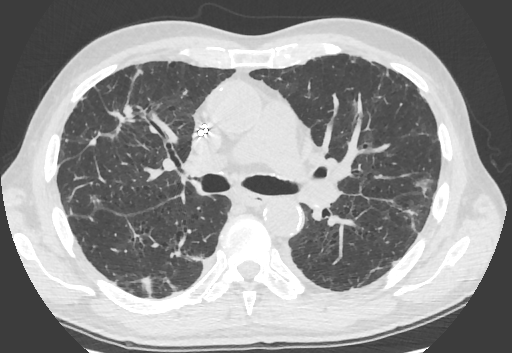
CT of the chest without contrast, an overview slice, then enlarged views.
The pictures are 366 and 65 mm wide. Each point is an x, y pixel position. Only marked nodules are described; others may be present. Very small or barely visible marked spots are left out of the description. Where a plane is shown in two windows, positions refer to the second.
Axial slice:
There are two pulmonary nodules on this slice. (1) 0.3 x 0.3 cm lung nodule in the right mid zone, subpleural, at (66, 140). (2) 1.0 x 0.8 cm solid lung nodule in the right lung, anteriorly, at (128, 111).
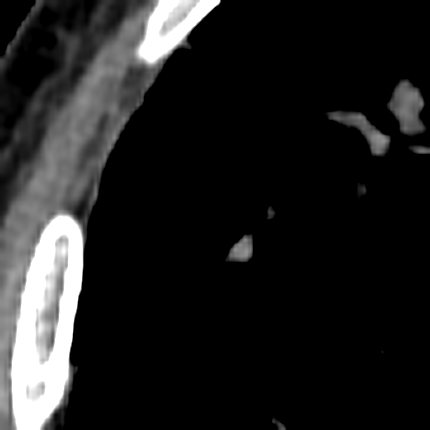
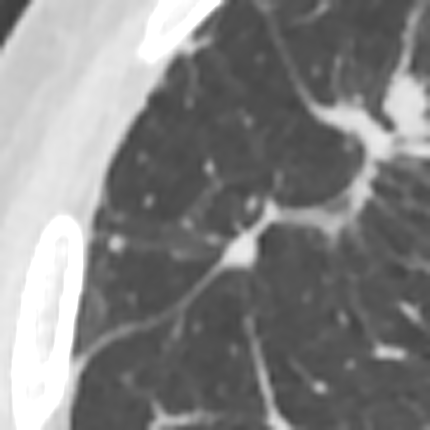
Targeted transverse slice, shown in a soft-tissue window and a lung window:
This slice shows a lung nodule of about 0.3 x 0.3 cm in the mid zone of the right lung, subpleural. Distance to the pleura is about 3 mm. Position: (118, 244).
Summary: Multiple pulmonary nodules in the right lung.